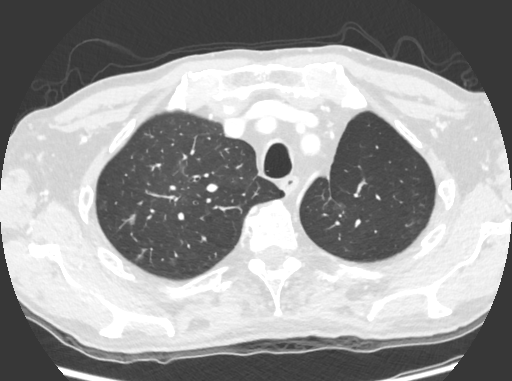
CT of the lungs, axial image, lung window (level -600, width 1500 HU).
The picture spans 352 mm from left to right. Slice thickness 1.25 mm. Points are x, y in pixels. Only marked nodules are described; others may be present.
Description: Nodule in the upper zone of the right lung, surrounded by aerated lung, about 5 mm. Location on the image: (133, 222).
Conclusion: Right upper lung: nodule, mean diameter 5 mm.